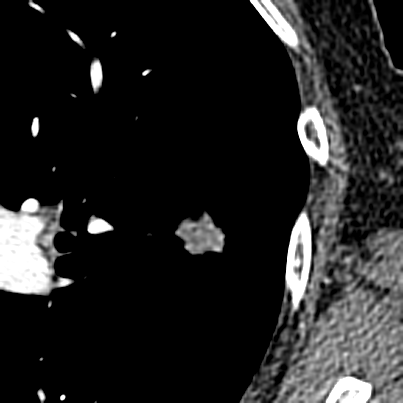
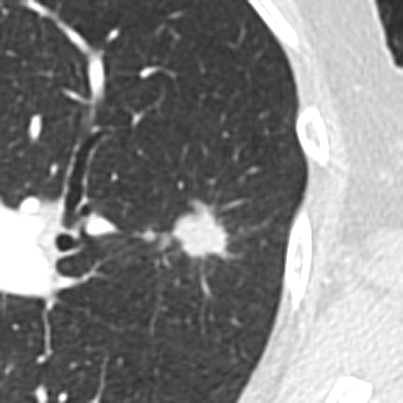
CT of the lungs, magnified axial slice, shown in a soft-tissue window and a lung window.
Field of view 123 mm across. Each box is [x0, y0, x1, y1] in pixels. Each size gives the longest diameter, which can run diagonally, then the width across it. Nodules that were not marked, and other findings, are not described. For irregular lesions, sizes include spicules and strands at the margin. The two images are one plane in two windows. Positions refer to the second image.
{"findings": "There is a solid nodule in the lung, away from the chest wall, measuring about 25 by 18 mm.", "appearance": "On the soft-tissue window it remains visible, about 20 HU.", "position": "[148, 199, 228, 259].", "impression": "25 mm solid nodule in the lung."}